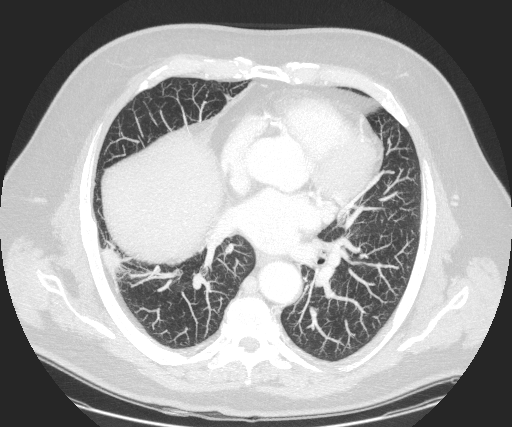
Chest CT, contrast-enhanced, 10 mm axial MIP, lung window (level -500, width 1500 HU).
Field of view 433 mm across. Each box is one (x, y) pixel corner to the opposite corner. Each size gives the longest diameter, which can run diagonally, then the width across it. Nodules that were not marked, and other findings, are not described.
This projection shows a solid nodule of about 2.5 x 1.5 cm in the right lower lobe. Location on the image: (102, 248) to (120, 276).